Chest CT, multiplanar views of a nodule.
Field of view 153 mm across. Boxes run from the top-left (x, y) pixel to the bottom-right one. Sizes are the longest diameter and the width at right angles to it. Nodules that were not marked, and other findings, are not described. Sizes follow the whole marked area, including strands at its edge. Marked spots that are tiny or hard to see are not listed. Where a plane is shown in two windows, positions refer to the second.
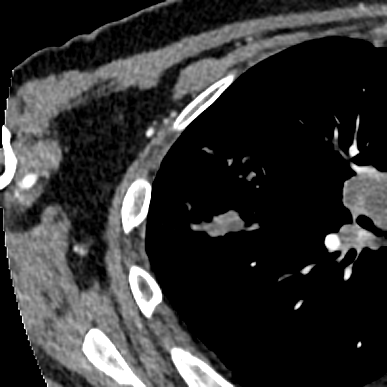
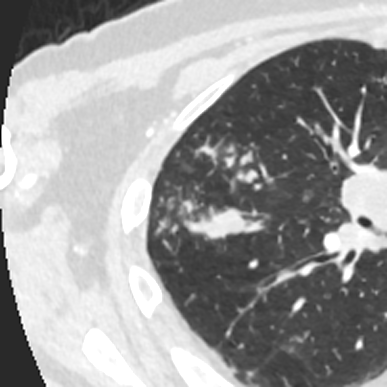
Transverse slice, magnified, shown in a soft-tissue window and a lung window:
This slice shows an irregular solid nodule of about 28 by 10 mm in the lung, surrounded by aerated lung. It is of soft-tissue attenuation, about 30 HU. Location on the image: (190, 211) to (259, 237).
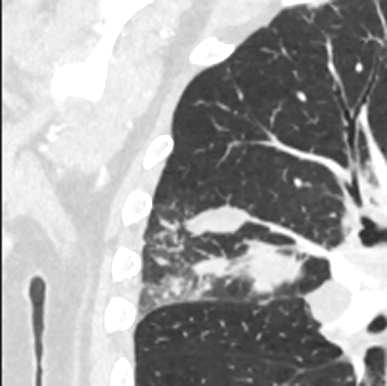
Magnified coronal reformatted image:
Solid nodule in the lung, about 24 by 10 mm. Location on the image: (188, 207) to (248, 231).
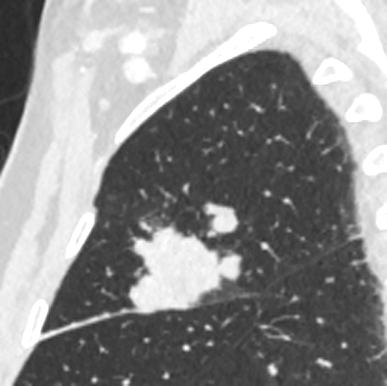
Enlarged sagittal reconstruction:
Solid nodule in the lung, about 12 by 10 mm. Its bounding box is (210, 207) to (235, 231).
Impression: Solid nodule in the lung. It has a volume of about 990 mm³ and a craniocaudal extent of 10 mm.